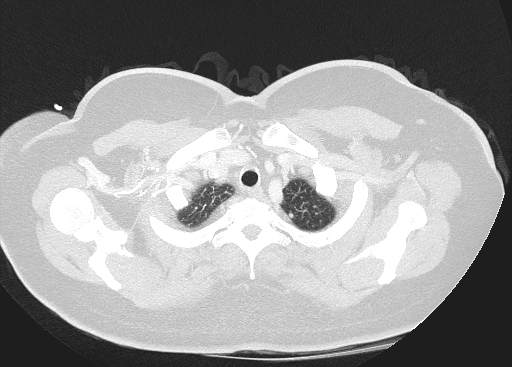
CT of the chest with intravenous contrast, 10 mm axial MIP, lung window settings.
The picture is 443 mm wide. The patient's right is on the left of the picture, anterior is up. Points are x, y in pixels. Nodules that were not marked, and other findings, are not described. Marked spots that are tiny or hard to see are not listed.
This projection shows an oval nodule of about 8 x 6 mm in the apical zone of the left lung. Location on the image: (291, 215).